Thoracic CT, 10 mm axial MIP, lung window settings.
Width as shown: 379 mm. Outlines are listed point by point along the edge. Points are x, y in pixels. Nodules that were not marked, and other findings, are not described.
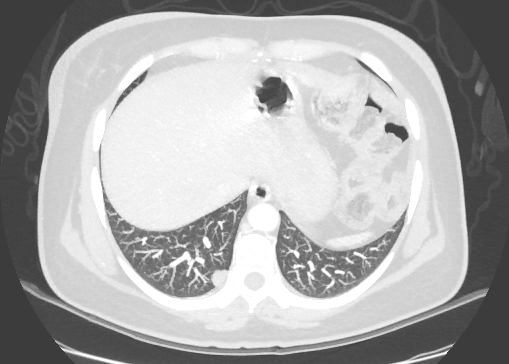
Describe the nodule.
A solid nodule is seen in the right basal lung, posterior; it measures about 16 by 11 mm on this projection.
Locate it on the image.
Outline: (228, 271) (226, 270) (215, 271) (211, 276) (211, 280) (215, 287) (223, 284) (228, 274).